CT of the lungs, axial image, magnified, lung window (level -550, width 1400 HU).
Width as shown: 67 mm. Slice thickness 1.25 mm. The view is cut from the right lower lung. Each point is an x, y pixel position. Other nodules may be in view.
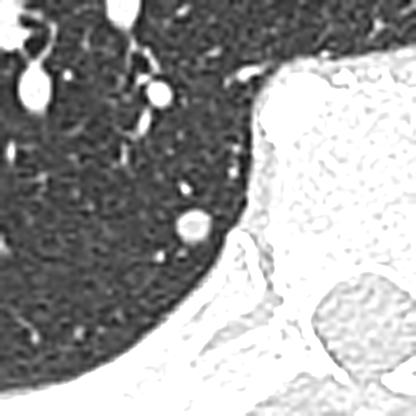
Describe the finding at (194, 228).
Solid lung nodule in the lower zone of the right lung, about 0.6 x 0.4 cm.